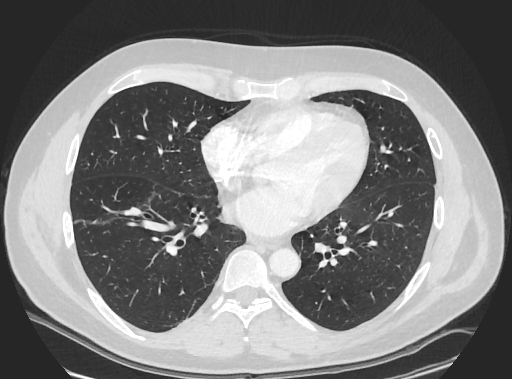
CT of the chest, contrast-enhanced, four axial slices from top to bottom, lung window (level -500, width 1500 HU).
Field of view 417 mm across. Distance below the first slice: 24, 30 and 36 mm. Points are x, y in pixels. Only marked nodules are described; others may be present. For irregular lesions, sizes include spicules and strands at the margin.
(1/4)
No marked nodule on this slice.
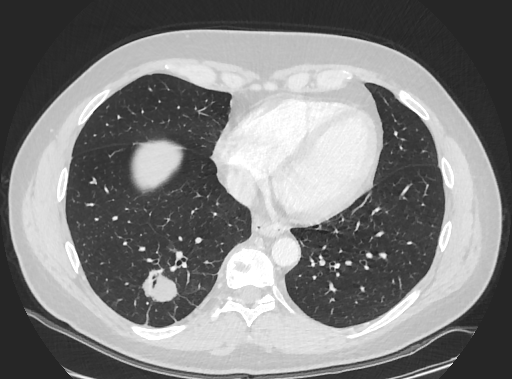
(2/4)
This slice shows a solid lung mass of about 28 x 21 mm in the basal zone of the right lung, posterior. It lies at (166, 290).
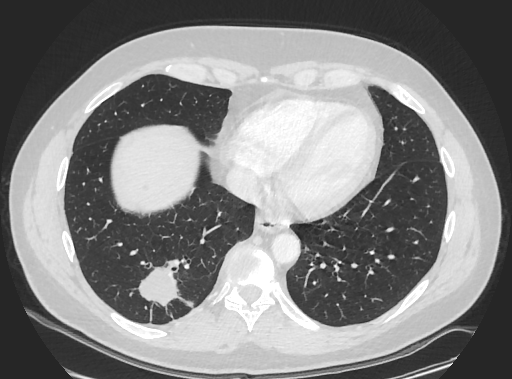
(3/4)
It measures about 33 x 32 mm on this slice. Location on the image: (160, 287).
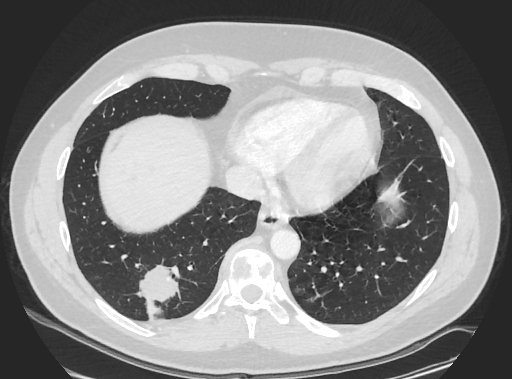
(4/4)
At this level it is about 44 x 32 mm. Position: (158, 286).
Conclusion: Solid lung mass in the basal zone of the right lung, up to 44 mm on these images.